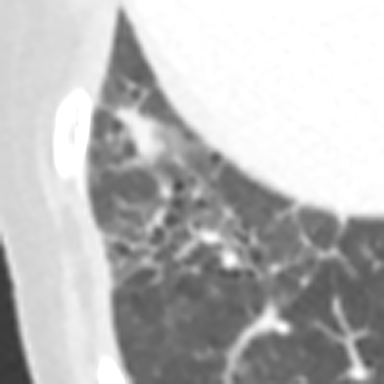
Thoracic CT, magnified axial image, lung window.
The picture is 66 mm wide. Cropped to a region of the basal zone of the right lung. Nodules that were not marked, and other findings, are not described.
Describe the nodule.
Solid lung nodule in the right basal lung, about 12 by 6 mm. It is larger on the slices below.